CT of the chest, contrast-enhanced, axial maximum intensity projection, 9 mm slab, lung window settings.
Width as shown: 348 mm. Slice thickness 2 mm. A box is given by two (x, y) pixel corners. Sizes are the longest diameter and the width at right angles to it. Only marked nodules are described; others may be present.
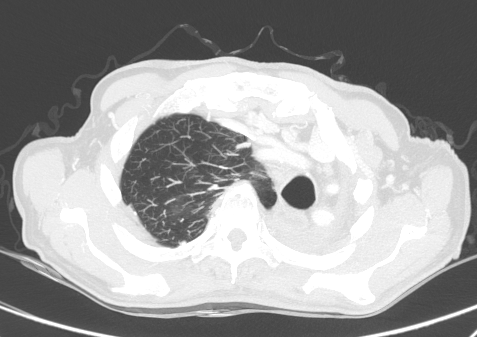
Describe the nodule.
Oval solid nodule in the right lung, posterior, about 0.7 x 0.5 cm.
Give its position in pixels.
Location on the image: (179, 240)-(187, 247).